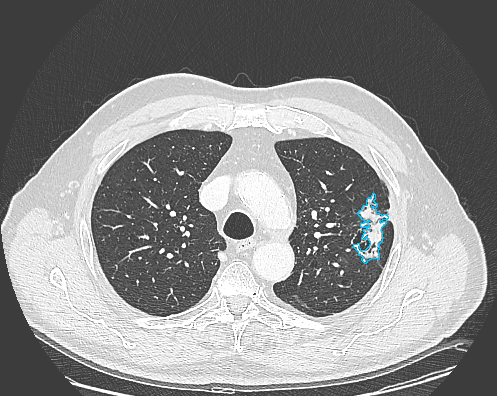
CT of the lungs with intravenous contrast, transverse slice, lung window (level -600, width 1600 HU).
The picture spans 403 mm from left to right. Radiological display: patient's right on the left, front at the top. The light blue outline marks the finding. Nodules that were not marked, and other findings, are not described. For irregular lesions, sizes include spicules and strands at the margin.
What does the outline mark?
A mass is seen in the left upper lobe; it measures about 5.6 x 2.4 cm on this slice.